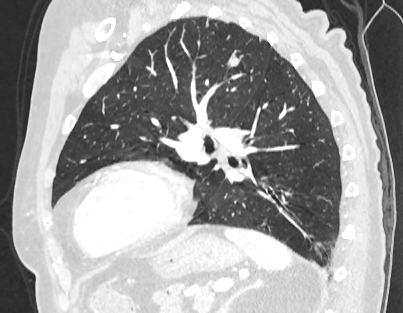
CT of the chest, sagittal reformatted image, lung window (level -550, width 1400 HU).
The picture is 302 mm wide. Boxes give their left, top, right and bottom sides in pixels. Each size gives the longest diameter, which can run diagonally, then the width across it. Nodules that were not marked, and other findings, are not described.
Findings: A solid nodule is seen in the upper lung; it measures about 0.9 x 0.8 cm on this plane. Position: left=228, top=57, right=239, bottom=66.
Conclusion: Upper zone: solid nodule, 0.9 cm.